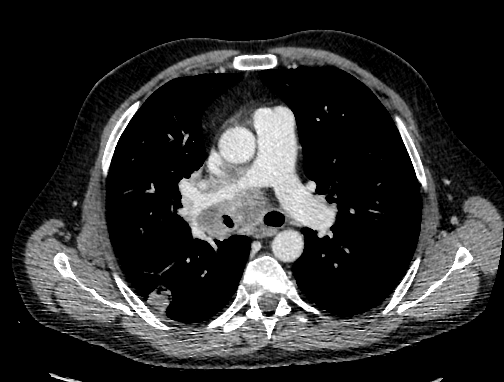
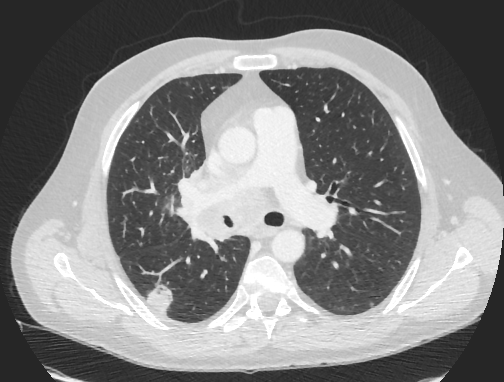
CT of the lungs, contrast-enhanced, axial slice, shown in a soft-tissue window and a lung window.
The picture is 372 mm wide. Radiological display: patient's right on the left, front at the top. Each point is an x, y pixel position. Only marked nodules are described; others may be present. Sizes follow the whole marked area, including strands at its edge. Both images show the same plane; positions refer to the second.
- Findings: This slice shows an irregularly shaped solid nodule of about 20 by 19 mm in the right lung, posterior, abutting the pleura.
- Appearance: It is dense throughout, with no ground-glass part. It is of soft-tissue attenuation, about 40 HU.
- Position: It lies at (160, 303).
- Impression: Right lung: solid nodule, 20 mm.